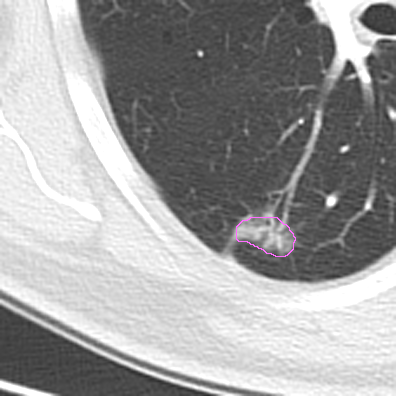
CT of the chest, axial slice, magnified, lung window (level -600, width 1500 HU).
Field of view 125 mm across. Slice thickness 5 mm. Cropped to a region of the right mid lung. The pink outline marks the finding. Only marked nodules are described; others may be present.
There is a pulmonary nodule in the mid zone of the right lung, measuring about 18 x 10 mm.